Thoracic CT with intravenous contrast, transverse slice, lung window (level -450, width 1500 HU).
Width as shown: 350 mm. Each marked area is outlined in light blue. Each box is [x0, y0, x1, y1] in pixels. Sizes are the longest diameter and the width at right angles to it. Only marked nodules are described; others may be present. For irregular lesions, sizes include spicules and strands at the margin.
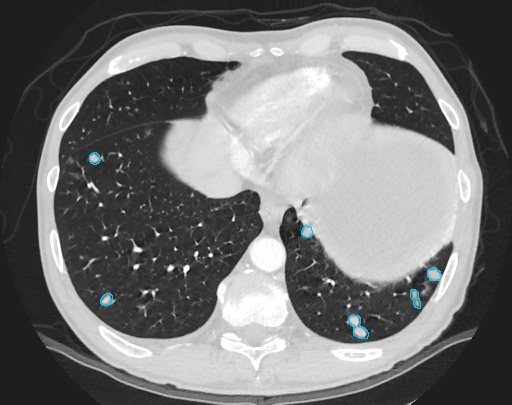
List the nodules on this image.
This slice shows at least six nodules. (1) Nodule, 7 mm, in the right lower lung, surrounded by aerated lung, within [90, 153, 99, 163]. (2) 8 x 6 mm nodule in the right lower zone, posterior, subpleural, within [101, 294, 111, 304]. (3) 7 mm nodule in the basal zone of the left lung, within [302, 227, 311, 236]. (4) 18 x 9 mm irregular nodule or cluster of touching nodules in the basal zone of the left lung, posterior, peripheral, within [350, 316, 367, 337]. (5) Nodule, 13 x 5 mm, in the basal zone of the left lung, posterior, close to the pleura, within [411, 290, 419, 307]. (6) Nodule, 9 mm, in the left basal zone, posteriorly, within [428, 268, 440, 279].